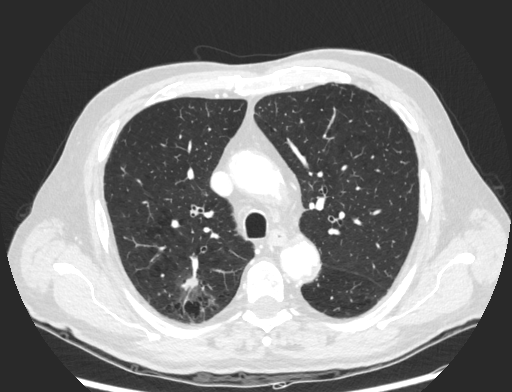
Thoracic CT, whole-chest slice followed by magnified views.
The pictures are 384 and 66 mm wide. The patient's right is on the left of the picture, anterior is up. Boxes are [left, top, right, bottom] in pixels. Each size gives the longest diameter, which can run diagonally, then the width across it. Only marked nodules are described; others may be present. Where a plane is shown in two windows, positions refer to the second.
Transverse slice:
A solid nodule is seen in the right upper zone, posterior, away from the chest wall; it measures about 15 by 9 mm on this slice. Its bounding box is [181, 276, 199, 290].
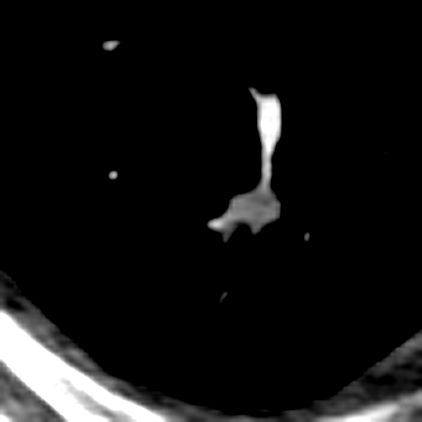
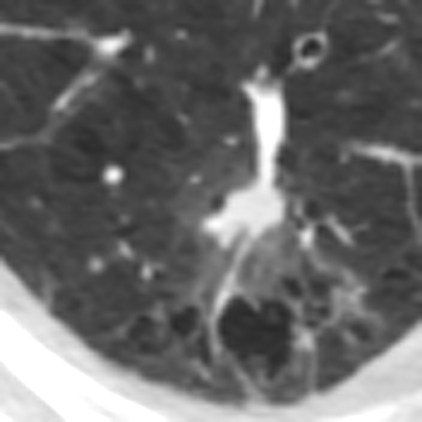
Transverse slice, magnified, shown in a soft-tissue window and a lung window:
Solid nodule in the upper zone of the right lung, away from the chest wall, about 15 by 9 mm. It is dense throughout, with no ground-glass part. Position: [201, 179, 292, 248].
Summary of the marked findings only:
Solid nodule in the right upper lung, up to 15 mm on these images.